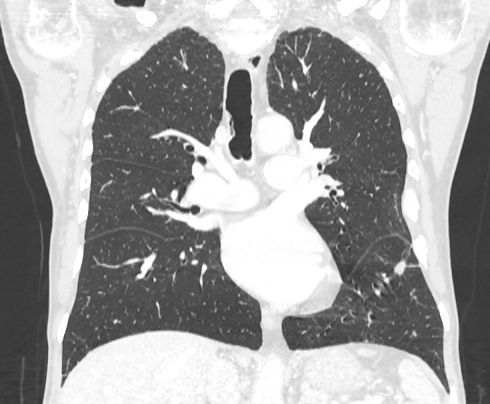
CT of the lungs, contrast-enhanced, coronal reformatted image, lung window.
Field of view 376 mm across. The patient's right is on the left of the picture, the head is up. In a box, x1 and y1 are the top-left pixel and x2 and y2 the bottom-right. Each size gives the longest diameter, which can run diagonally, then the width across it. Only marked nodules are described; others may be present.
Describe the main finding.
Solid nodule in the lower zone of the left lung, about 11 x 9 mm.
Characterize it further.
It is dense throughout, with no ground-glass part.
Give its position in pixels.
Its bounding box is x1=395 y1=261 x2=406 y2=274.